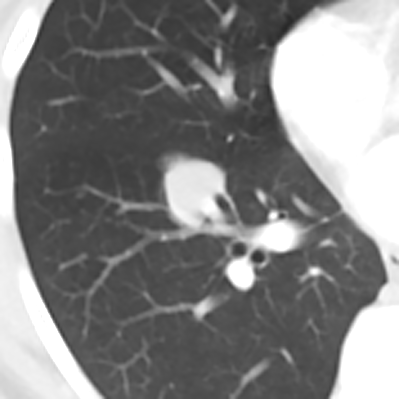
CT of the lungs, transverse slice, magnified, lung window.
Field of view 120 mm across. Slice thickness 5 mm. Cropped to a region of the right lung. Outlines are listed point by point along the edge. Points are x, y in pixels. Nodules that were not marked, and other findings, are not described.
There is a solid pulmonary nodule in the right lung, away from the chest wall, measuring about 2.1 x 1.8 cm. It is dense throughout, with no ground-glass part. Outline: 181,160 170,168 165,191 178,220 191,228 199,228 205,219 205,207 215,202 216,196 223,191 223,174 204,162.